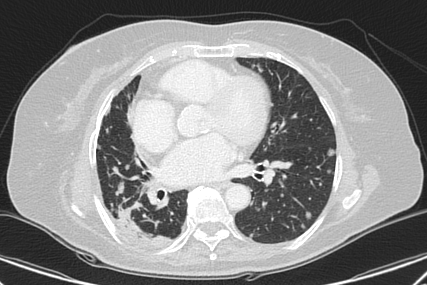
CT of the lungs, contrast-enhanced, series of seven axial images, cranial to caudal, lung window.
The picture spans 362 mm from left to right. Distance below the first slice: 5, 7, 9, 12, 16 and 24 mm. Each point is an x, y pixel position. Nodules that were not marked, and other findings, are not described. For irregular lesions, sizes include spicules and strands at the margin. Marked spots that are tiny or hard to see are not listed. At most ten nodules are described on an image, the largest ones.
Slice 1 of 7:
At least seven nodules are seen on this slice. (1) Cluster of touching nodules or irregular nodule, 7 by 3 mm, in the left lung, anteriorly, at (259, 69). (2) Nodule, 4 mm, in the left lung, posteriorly, away from the chest wall, at (282, 195). (3) Nodule, 5 by 3 mm, in the left lung, posteriorly, in contact with the chest wall pleura, at (303, 226). (4) 7 by 5 mm nodule in the left lung, posteriorly, subpleural, at (308, 215). (5) Nodule, 3 mm, in the left lung, subpleural, at (320, 184). (6) Nodule, 4 mm, in the left lung, at (329, 171). (7) Nodule, 7 mm, in the left lung, in contact with the chest wall pleura, at (331, 152).
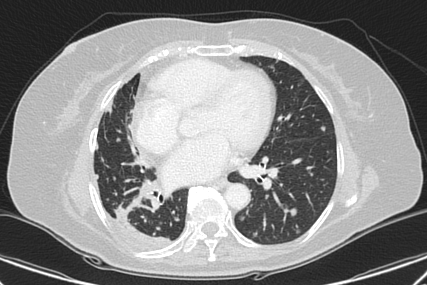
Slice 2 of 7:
This slice shows seven pulmonary nodules. (1) 5 mm nodule in the left lung, posterior, at (242, 219). (2) 4 mm nodule in the left lung, posterior, close to the pleura, at (255, 234). (3) 4 mm nodule in the left lung, posterior, at (267, 196). (4) 4 mm nodule in the left lung, posteriorly, surrounded by aerated lung, at (286, 211). (5) Nodule, 7 mm, in the left lung, posterior, surrounded by aerated lung, at (293, 212). (6) Nodule, 4 mm, in the left lung, posterior, at (298, 232). (7) Nodule, 4 mm, in the left lung, at (323, 128).
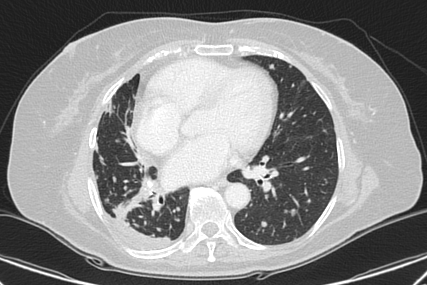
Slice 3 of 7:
There are six pulmonary nodules on this slice. (1) 5 mm nodule in the left lung, posterior, at (264, 224). (2) 5 mm nodule in the left lung, anteriorly, at (272, 67). (3) 3 mm nodule in the left lung, posterior, surrounded by aerated lung, at (286, 211). (4) Nodule, 3 mm, in the left lung, anteriorly, abutting the pleura, at (290, 67). (5) Nodule, 7 by 5 mm, in the left lung, posteriorly, away from the chest wall, at (293, 211). (6) 3 mm nodule in the left lower zone, posteriorly, at (306, 210).
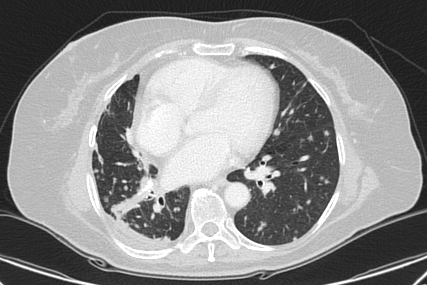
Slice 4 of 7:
This slice shows at least 11 nodules. (1) Cluster of touching nodules or irregular nodule, 10 by 7 mm, in the left lung, posteriorly, peripheral, at (263, 225). (2) 5 mm nodule in the left lung, anteriorly, at (272, 67). (3) 7 mm nodule in the left lung, at (276, 133). (4) 3 mm nodule in the left lung, posteriorly, at (294, 210). (5) Nodule, 4 mm, in the left lower lung, posteriorly, at (296, 232). (6) Nodule, 4 mm, in the left lung, at (302, 140). (7) Nodule, 6 by 4 mm, in the left lower lung, posteriorly, at (308, 202). (8) 5 mm nodule in the left lung, at (310, 138). (9) Irregular nodule or cluster of touching nodules, 9 by 5 mm, in the left lower lung, at (327, 182). (10) 6 mm nodule in the left lung, subpleural, at (327, 134).
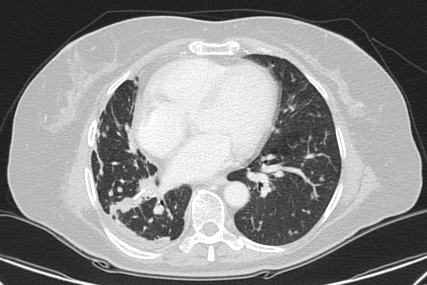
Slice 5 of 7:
This slice shows at least 11 nodules. (1) 10 by 5 mm irregular nodule or cluster of touching nodules in the left lung, posterior, at (260, 222). (2) Nodule, 5 by 2 mm, in the left lung, anterior, at (272, 65). (3) 6 by 4 mm nodule in the left lung, at (278, 131). (4) Cluster of touching nodules or irregular nodule, 10 by 6 mm, in the lower zone of the left lung, posteriorly, subpleural, at (296, 232). (5) 4 mm nodule in the left lower zone, away from the chest wall, at (303, 164). (6) Nodule, 4 mm, in the left lower zone, posterior, subpleural, at (308, 212). (7) Nodule, 6 by 4 mm, in the left lower lung, posteriorly, at (312, 195). (8) 4 mm nodule in the left lower lung, surrounded by aerated lung, at (316, 149). (9) Nodule, 5 by 3 mm, in the left lower zone, peripheral, at (319, 115). (10) Nodule, 7 by 5 mm, in the left lower zone, at (322, 179).
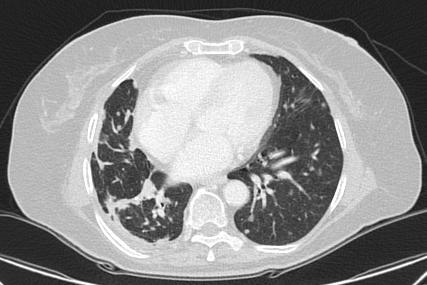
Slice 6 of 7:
There are ten pulmonary nodules on this slice. (1) 6 mm nodule in the lower zone of the left lung, posterior, at (247, 231). (2) 7 by 5 mm nodule in the lower zone of the left lung, posteriorly, surrounded by aerated lung, at (251, 218). (3) Nodule, 4 mm, in the left lower lung, posterior, at (271, 215). (4) Nodule, 4 mm, in the lower zone of the left lung, anteriorly, at (285, 72). (5) 3 mm nodule in the lower zone of the left lung, posteriorly, at (290, 233). (6) Nodule, 5 mm, in the left lower lung, posterior, surrounded by aerated lung, at (292, 192). (7) Nodule, 5 mm, in the left lower lung, surrounded by aerated lung, at (312, 168). (8) 5 by 3 mm nodule in the left lower lung, at (313, 128). (9) Nodule, 5 by 3 mm, in the left lower zone, at (320, 174). (10) 6 by 4 mm nodule in the left lower zone, anterior, abutting the pleura, at (323, 104).
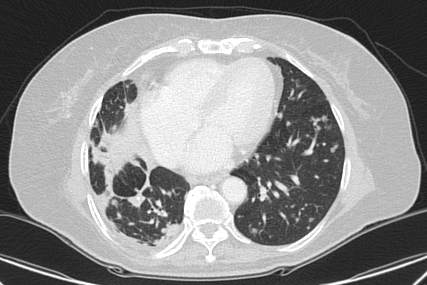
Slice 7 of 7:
This slice shows at least 11 nodules. (1) Nodule, 4 mm, in the left lower zone, posterior, at (240, 217). (2) Nodule, 6 mm, in the left lower lung, posterior, at (254, 230). (3) 8 by 5 mm cluster of touching nodules or irregular nodule in the left lower lung, at (280, 116). (4) 6 mm nodule in the left lower zone, away from the chest wall, at (288, 124). (5) Nodule, 6 mm, in the left lower zone, posteriorly, surrounded by aerated lung, at (293, 215). (6) Nodule, 4 mm, in the left lower zone, posteriorly, at (308, 228). (7) Nodule, 6 by 4 mm, in the left lower zone, posterior, peripheral, at (310, 219). (8) Irregular nodule or cluster of touching nodules, 18 by 13 mm, in the left lower zone, close to the pleura, at (324, 119). (9) Cluster of touching nodules or irregular nodule, 8 by 6 mm, in the left lower lung, close to the pleura, at (329, 128). (10) Nodule, 8 by 5 mm, in the left lower zone, close to the pleura, at (333, 150).
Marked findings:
These slices show multiple nodules in the left lung.